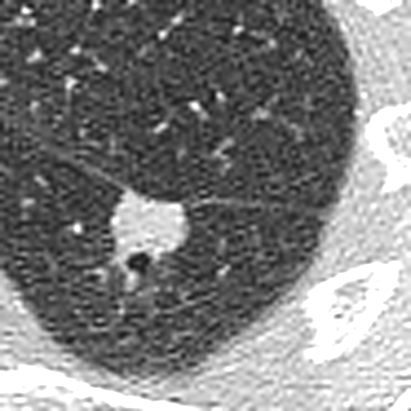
CT of the chest, magnified axial slice, lung window (level -500, width 1500 HU).
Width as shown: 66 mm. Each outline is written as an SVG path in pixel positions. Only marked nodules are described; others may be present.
FINDINGS: A solid nodule is seen in the lung, surrounded by aerated lung; it measures about 13 x 12 mm on this slice. Outline: M111 227L121 259L131 251L169 255L189 239L179 204L133 190Z.
IMPRESSION: 13 mm solid nodule in the lung.